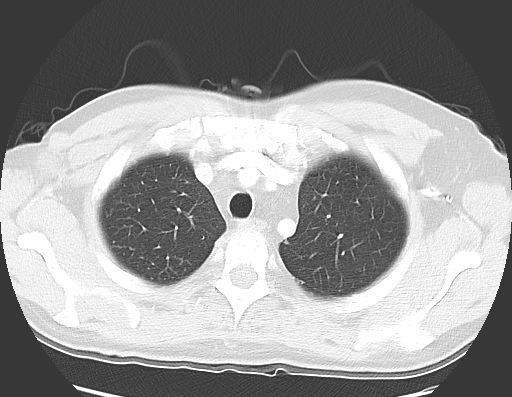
Thoracic CT with intravenous contrast, series of seven axial images, cranial to caudal, lung window.
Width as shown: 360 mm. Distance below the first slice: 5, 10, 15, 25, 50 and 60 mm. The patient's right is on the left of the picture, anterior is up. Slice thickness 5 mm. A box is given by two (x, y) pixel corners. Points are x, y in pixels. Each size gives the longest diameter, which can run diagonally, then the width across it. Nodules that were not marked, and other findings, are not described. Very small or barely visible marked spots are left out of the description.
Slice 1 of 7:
This slice shows a nodule of about 3 mm in the left apical zone, against the mediastinum or hilum. It lies at (287, 243).
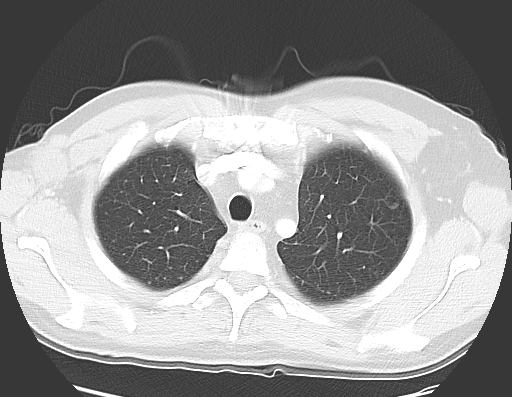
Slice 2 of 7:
This slice shows a nodule of about 4 by 2 mm in the right upper zone, posteriorly. Position: (150, 282).
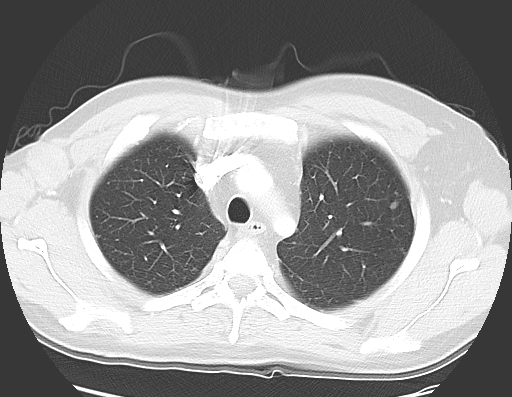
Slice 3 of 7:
This slice shows two pulmonary nodules. (1) Nodule, 4 mm, in the right upper lung, abutting the pleura, at (98, 236). (2) 7 by 5 mm nodule in the left upper lung, subpleural, within (391, 202)-(398, 210).
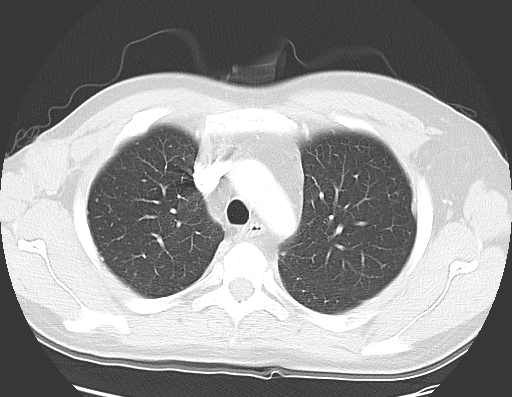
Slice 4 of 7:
Three nodules are seen on this slice. (1) Nodule, 3 mm, in the right upper zone, peripheral, at (96, 200). (2) Nodule, 3 mm, in the right upper zone, anteriorly, close to the pleura, at (137, 144). (3) 4 mm nodule in the left upper lung, against the mediastinum or hilum, at (283, 253).
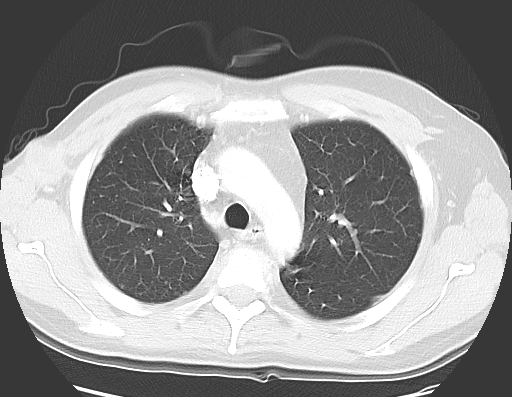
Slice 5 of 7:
Three nodules are seen on this slice. (1) Nodule, 4 mm, in the right upper lung, posteriorly, in contact with the chest wall pleura, at (122, 286). (2) 4 mm nodule in the right upper zone, posterior, at (166, 282). (3) Nodule, 3 mm, in the right upper lung, posterior, against the mediastinum or hilum, at (184, 293).
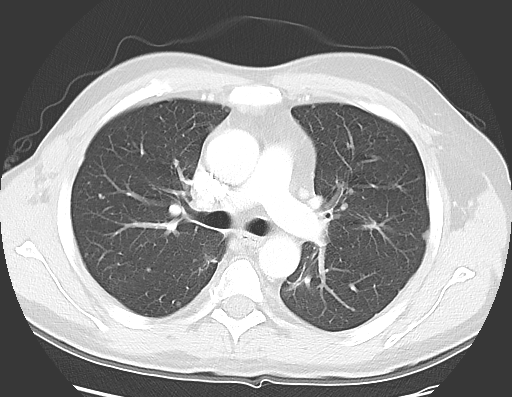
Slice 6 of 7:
At least six nodules are seen on this slice. (1) 5 mm nodule in the right lung, posterior, away from the chest wall, at (149, 269). (2) 3 mm nodule in the right lung, anteriorly, subpleural, at (160, 106). (3) 5 mm nodule in the right lung, posterior, within (175, 301)-(182, 307). (4) 3 mm nodule in the left mid lung, anteriorly, at (313, 107). (5) 4 mm nodule in the left lung, away from the chest wall, at (351, 192). (6) 8 by 5 mm nodule in the left lung, abutting the pleura, within (423, 230)-(429, 241).
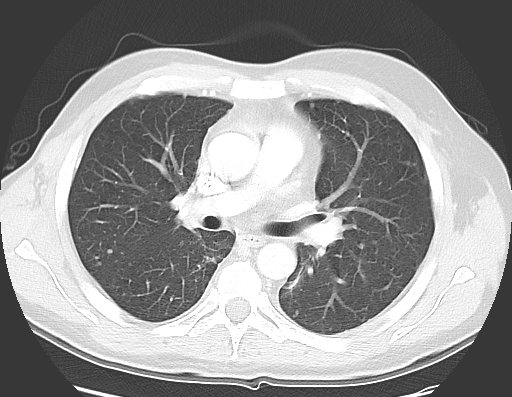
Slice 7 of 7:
At least five nodules are seen on this slice. (1) 4 mm cluster of touching nodules or irregular nodule in the right mid zone, posteriorly, subpleural, within (95, 257)-(101, 266). (2) 4 mm nodule in the right mid zone, surrounded by aerated lung, at (110, 251). (3) 6 by 4 mm nodule in the mid zone of the left lung, posteriorly, at (296, 313). (4) 4 mm nodule in the left mid zone, anteriorly, subpleural, at (313, 105). (5) 4 by 2 mm nodule in the left mid lung, away from the chest wall, at (362, 245).
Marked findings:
These slices show multiple nodules in both lungs.